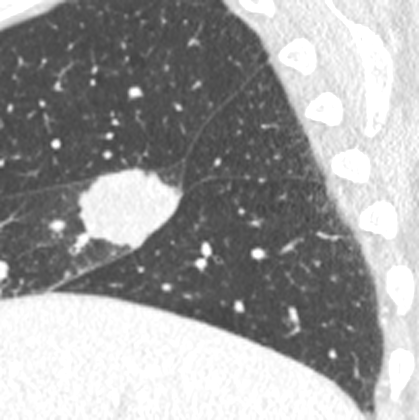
CT of the lungs, enlarged sagittal reformat, lung window (level -600, width 1500 HU).
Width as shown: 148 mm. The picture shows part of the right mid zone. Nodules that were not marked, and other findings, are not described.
Solid lung mass in the right mid zone, about 34 by 28 mm. It is dense throughout, with no ground-glass part.